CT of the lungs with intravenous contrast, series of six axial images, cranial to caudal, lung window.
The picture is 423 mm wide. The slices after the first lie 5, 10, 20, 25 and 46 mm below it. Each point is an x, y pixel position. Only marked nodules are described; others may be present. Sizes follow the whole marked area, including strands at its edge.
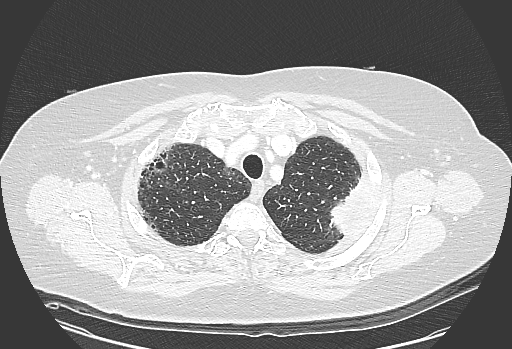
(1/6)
A solid mass is seen in the left upper zone; it measures about 54 by 23 mm on this slice. It is larger on the slices below. Location on the image: (344, 214).
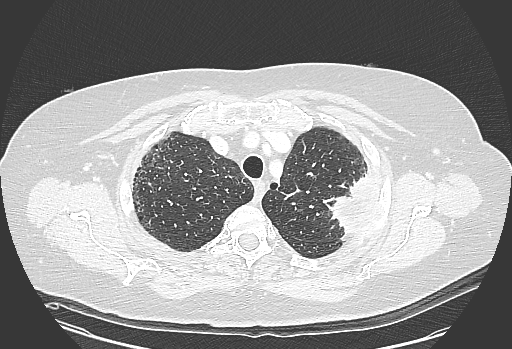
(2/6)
At this level it is about 61 by 28 mm. It lies at (349, 210).
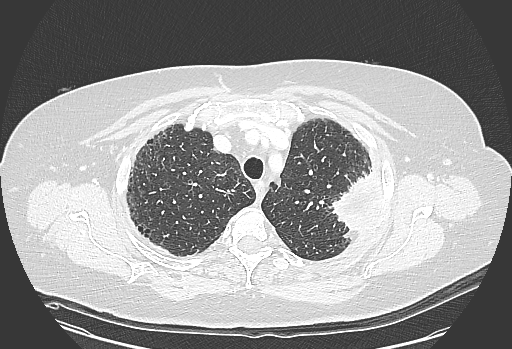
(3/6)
About 61 by 32 mm here. It is dense throughout, with no ground-glass part. It lies at (353, 209).
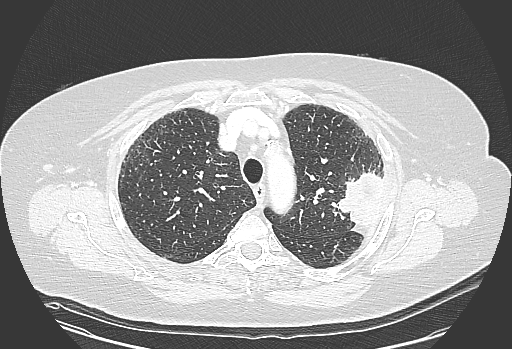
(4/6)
At this level it is about 52 by 34 mm. Position: (362, 199).
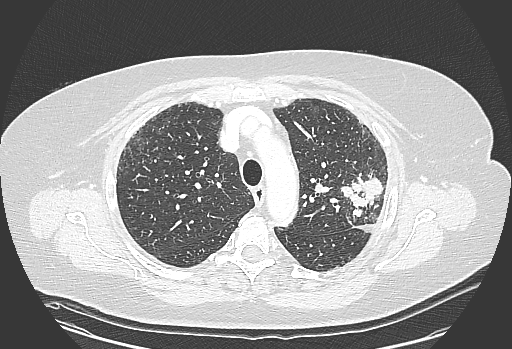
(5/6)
It measures about 37 by 32 mm on this slice. It is larger on the slices above. Location on the image: (364, 193).
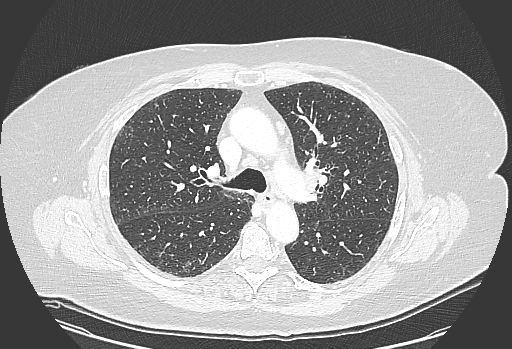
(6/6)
No nodule is marked on this slice.
Impression: Solid mass in the left upper lung, up to 61 mm on these images.